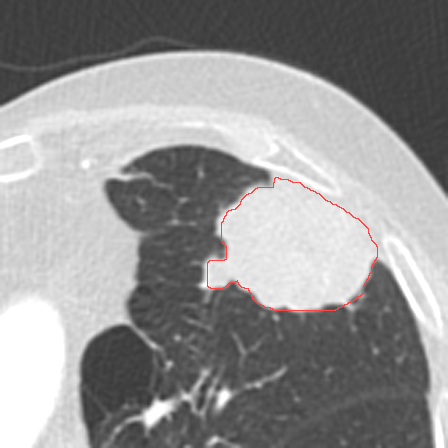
Chest CT, targeted axial image, lung window settings.
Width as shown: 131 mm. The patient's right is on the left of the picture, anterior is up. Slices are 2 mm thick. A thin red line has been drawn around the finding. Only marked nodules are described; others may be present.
Findings: A solid mass is seen in the lung, abutting the pleura; it measures about 5.0 x 4.1 cm on this slice.
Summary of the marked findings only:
Solid mass in the lung, 5.0 cm.